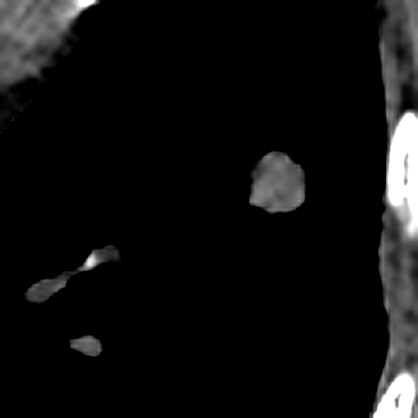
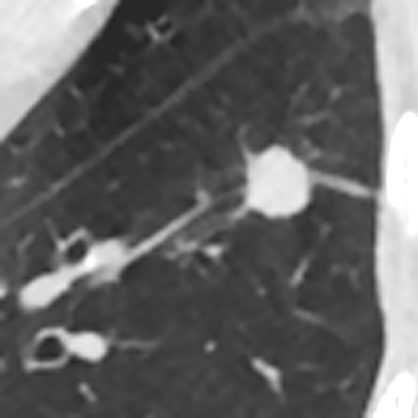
Thoracic CT, magnified transverse slice, mediastinal window, then lung window.
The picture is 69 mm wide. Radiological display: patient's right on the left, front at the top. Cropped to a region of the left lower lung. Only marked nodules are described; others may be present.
Findings: This slice shows a solid nodule of about 14 by 12 mm in the lower zone of the left lung.
Summary: Solid nodule in the left lower lung, 14 mm.